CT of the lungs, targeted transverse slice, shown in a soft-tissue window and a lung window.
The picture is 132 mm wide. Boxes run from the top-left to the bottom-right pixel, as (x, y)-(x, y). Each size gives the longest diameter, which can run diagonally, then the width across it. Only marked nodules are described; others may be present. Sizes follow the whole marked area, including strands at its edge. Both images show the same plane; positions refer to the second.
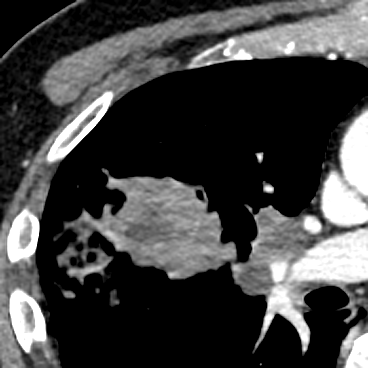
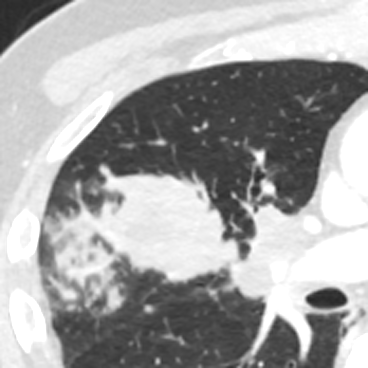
This slice shows a solid mass of about 68 by 51 mm in the lung. On the soft-tissue window it remains visible, about 60 HU. It lies within (50, 171)-(236, 312).